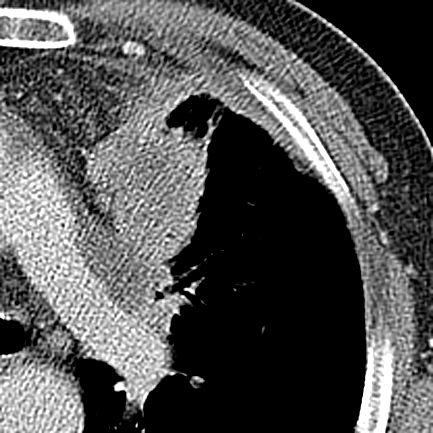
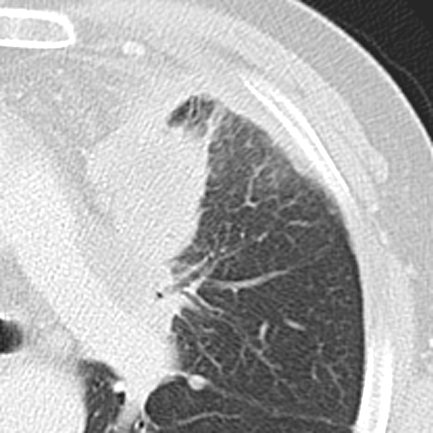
Thoracic CT, enlarged axial slice, mediastinal window, then lung window.
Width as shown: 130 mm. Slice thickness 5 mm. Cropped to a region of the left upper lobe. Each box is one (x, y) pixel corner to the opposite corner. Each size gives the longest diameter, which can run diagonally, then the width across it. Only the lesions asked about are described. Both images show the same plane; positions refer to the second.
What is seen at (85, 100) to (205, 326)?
Solid lung mass in the left upper lobe, about 68 x 35 mm. It is of uniform soft-tissue density and hides the vessels within it. On the soft-tissue window it remains visible, about 60 HU.